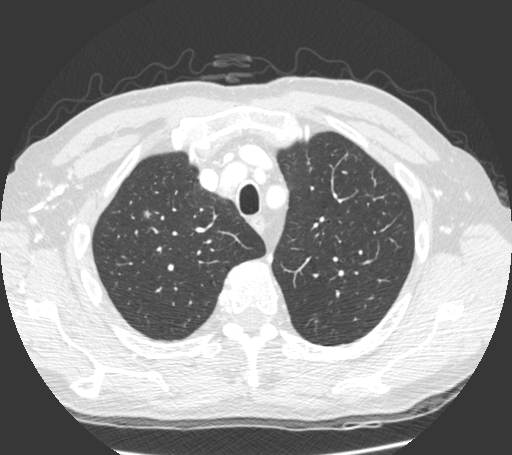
CT of the lungs with intravenous contrast, axial image, lung window settings.
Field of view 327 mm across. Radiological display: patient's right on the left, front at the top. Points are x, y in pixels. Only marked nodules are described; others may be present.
FINDINGS: This slice shows a lung nodule of about 0.4 x 0.4 cm in the right upper lobe, surrounded by aerated lung. Position: (147, 214).
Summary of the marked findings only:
Lung nodule in the right upper lobe, 0.4 cm in average diameter.